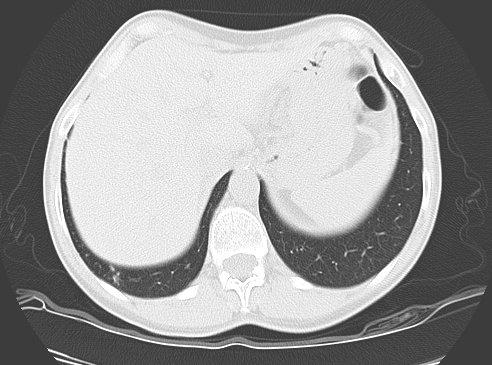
Chest CT, non-contrast, axial image, lung window settings.
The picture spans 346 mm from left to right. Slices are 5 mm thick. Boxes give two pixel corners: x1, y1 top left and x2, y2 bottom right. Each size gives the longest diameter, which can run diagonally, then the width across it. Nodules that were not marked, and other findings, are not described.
FINDINGS: This slice shows two pulmonary nodules. (1) 6 x 4 mm nodule in the right lower lobe, posterior, within x1=109 y1=265 x2=115 y2=271. (2) 11 x 7 mm nodule in the right lower lobe, posterior, within x1=111 y1=271 x2=120 y2=286.
Summary: Two pulmonary nodules in the right lung, the largest 11 mm on this slice.